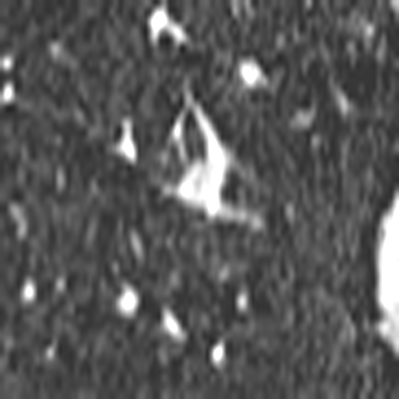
CT of the lungs, coronal reconstruction, magnified, lung window settings.
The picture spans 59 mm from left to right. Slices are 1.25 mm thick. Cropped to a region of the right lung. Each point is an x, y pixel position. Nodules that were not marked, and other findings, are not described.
{"findings": "There is a solid nodule in the right lung, measuring about 1.0 x 0.7 cm.", "appearance": "It is of uniform soft-tissue density and hides the vessels within it.", "position": "(205, 183).", "impression": "Solid nodule in the right lung, 0.8 cm in average diameter."}